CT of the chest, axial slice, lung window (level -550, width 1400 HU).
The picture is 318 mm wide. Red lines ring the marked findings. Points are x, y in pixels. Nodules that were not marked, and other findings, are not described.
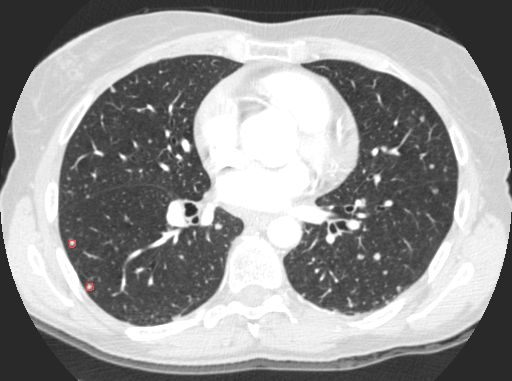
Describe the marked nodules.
Two nodules are seen on this slice. (1) 4 mm nodule in the right lung, close to the pleura, at (72, 243). (2) 4 mm nodule in the right lung, posteriorly, in contact with the chest wall pleura, at (89, 287).